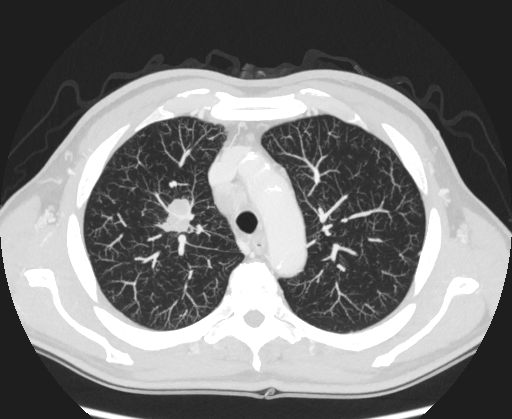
CT of the chest with intravenous contrast, 11 mm axial MIP, lung window (level -450, width 1500 HU).
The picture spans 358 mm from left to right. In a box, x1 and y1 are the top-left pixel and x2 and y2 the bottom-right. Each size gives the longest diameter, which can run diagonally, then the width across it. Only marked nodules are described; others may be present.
Findings: This projection shows a solid lung nodule of about 24 x 19 mm in the right upper lobe. Location on the image: x1=166 y1=199 x2=190 y2=232.
Impression: 24 mm solid lung nodule in the right upper lobe.